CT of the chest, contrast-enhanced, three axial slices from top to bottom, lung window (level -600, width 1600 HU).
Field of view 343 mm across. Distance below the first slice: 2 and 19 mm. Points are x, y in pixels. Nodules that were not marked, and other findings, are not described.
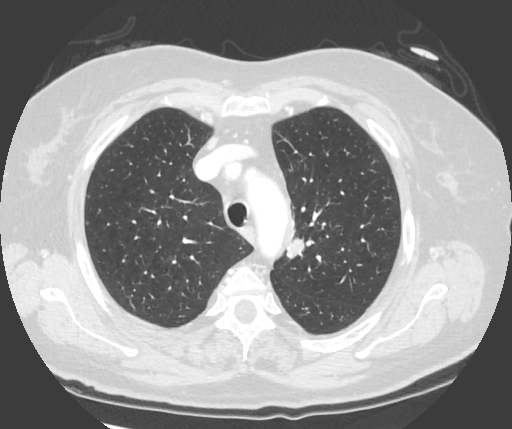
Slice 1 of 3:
Solid nodule in the left upper lobe, about 1.2 x 0.9 cm. It is larger on the slices above. Position: (297, 246).
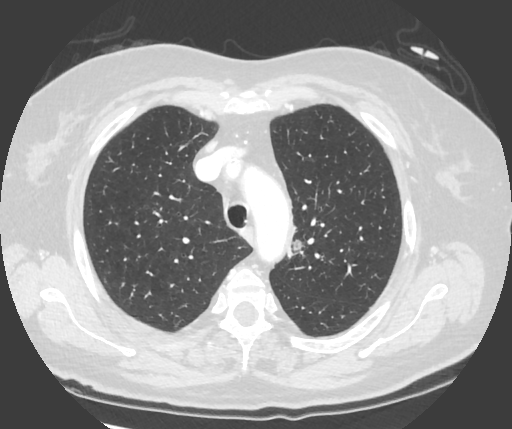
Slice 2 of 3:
At this level it is about 0.7 x 0.6 cm. This slice passes near its lower edge. Location on the image: (297, 245).
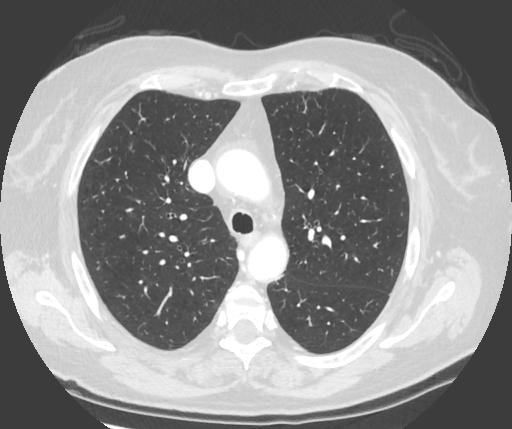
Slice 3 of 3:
No nodule is marked on this slice.
Summary: Nodule in the left upper lobe, up to 1.2 cm on these images.